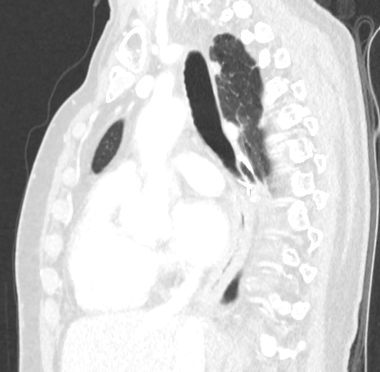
Thoracic CT, contrast-enhanced, sagittal reformatted image, lung window.
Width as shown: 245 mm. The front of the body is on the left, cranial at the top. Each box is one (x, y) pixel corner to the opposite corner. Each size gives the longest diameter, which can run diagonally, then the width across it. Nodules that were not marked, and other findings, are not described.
FINDINGS: There is a solid nodule in the apical zone, measuring about 10 by 8 mm. Its bounding box is (211, 62) to (221, 73).